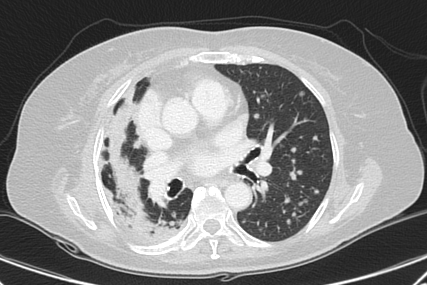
Chest CT, contrast-enhanced, axial slice, lung window settings.
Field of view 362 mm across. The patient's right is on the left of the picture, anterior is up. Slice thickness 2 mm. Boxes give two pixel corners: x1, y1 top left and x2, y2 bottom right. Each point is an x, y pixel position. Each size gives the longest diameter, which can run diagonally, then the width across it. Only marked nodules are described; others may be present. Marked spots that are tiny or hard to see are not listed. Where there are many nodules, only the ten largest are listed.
FINDINGS: At least 12 nodules are seen on this slice. (1) 0.5 x 0.5 cm nodule in the left mid zone, at (257, 116). (2) Nodule, 0.7 x 0.6 cm, in the left mid zone, posteriorly, surrounded by aerated lung, within x1=284 y1=197 x2=290 y2=203. (3) Nodule, 0.5 x 0.4 cm, in the mid zone of the left lung, posteriorly, subpleural, at (289, 221). (4) Nodule, 0.4 x 0.3 cm, in the left mid zone, at (294, 160). (5) Solid nodule, 0.8 x 0.5 cm, in the left mid zone, posterior, within x1=290 y1=171 x2=296 y2=180. (6) 0.6 x 0.5 cm nodule in the left mid zone, away from the chest wall, at (294, 149). (7) 0.4 x 0.4 cm nodule in the left mid lung, posterior, at (294, 214). (8) 0.5 x 0.4 cm solid nodule in the mid zone of the left lung, posterior, at (299, 172). (9) 0.6 x 0.4 cm nodule in the mid zone of the left lung, anterior, peripheral, at (302, 94). (10) Cluster of touching nodules or irregular nodule, 0.5 x 0.3 cm, in the left mid lung, posterior, close to the pleura, within x1=299 y1=200 x2=308 y2=205.
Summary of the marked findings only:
Multiple pulmonary nodules in the left lung, up to 0.8 cm here.